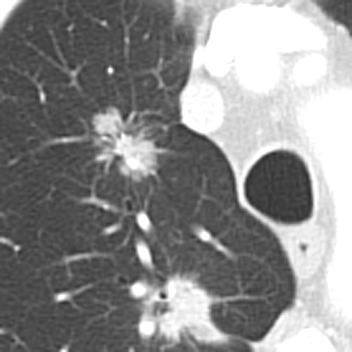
Thoracic CT, three magnified axial slices from top to bottom, lung window settings.
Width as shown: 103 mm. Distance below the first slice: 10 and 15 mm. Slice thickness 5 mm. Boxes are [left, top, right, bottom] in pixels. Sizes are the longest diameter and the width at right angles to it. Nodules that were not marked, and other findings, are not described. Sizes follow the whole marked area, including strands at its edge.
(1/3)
Three nodules are seen on this slice. (1) Solid nodule, 0.9 x 0.9 cm, within [94, 109, 125, 138]. (2) 1.5 x 1.4 cm solid nodule, within [116, 134, 159, 181]. (3) Solid nodule, 2.0 x 1.7 cm, within [162, 284, 222, 343].
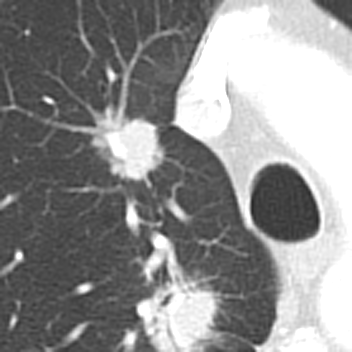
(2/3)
This slice shows two pulmonary nodules. (1) 1.6 x 1.2 cm solid nodule, within [122, 124, 164, 176]. (2) Solid nodule, 1.8 x 1.2 cm, within [175, 291, 217, 346].
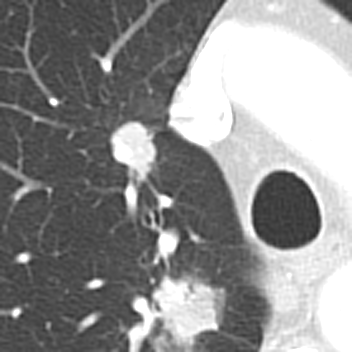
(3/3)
There are two pulmonary nodules on this slice. (1) Solid nodule, 1.7 x 1.0 cm, within [117, 124, 156, 180]. (2) 2.0 x 1.9 cm solid nodule, surrounded by aerated lung, within [157, 284, 217, 343].
IMPRESSION: These slices show two nodules.